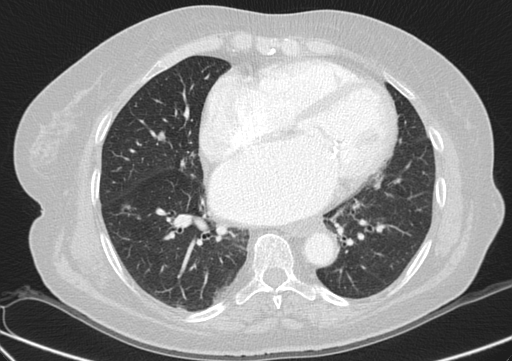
CT of the chest, whole-chest slice followed by magnified views.
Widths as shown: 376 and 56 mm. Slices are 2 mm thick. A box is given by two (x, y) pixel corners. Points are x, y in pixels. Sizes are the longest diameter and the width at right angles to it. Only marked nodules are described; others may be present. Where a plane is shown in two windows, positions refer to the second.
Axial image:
Three nodules are seen on this slice. (1) Part-solid lung nodule, 4 mm, in the right lower lung, at (128, 207). (2) 7 mm solid lung nodule in the right lung, away from the chest wall, within (158, 131)-(165, 140). (3) Solid lung nodule, 8 x 4 mm, in the lower zone of the right lung, surrounded by aerated lung, at (183, 162).
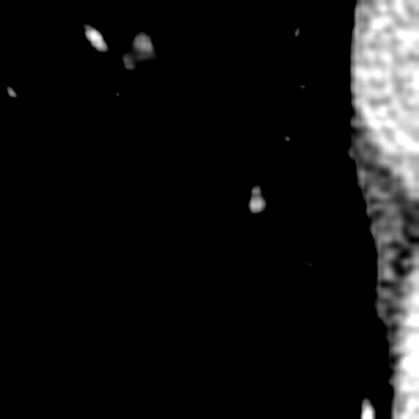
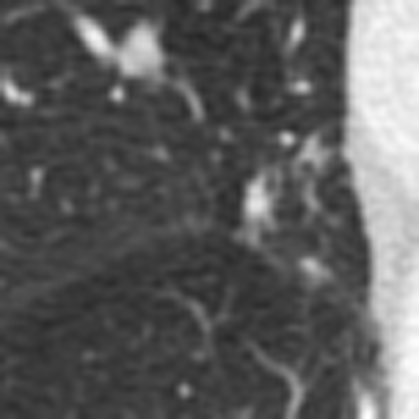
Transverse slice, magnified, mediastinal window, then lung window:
There are two pulmonary nodules on this slice. (1) Solid lung nodule, 8 x 6 mm, in the right lung, surrounded by aerated lung, within (121, 22)-(164, 76). (2) 8 x 4 mm solid lung nodule in the lower zone of the right lung, away from the chest wall, within (243, 171)-(275, 234).
Summary: Multiple pulmonary nodules in the right lung.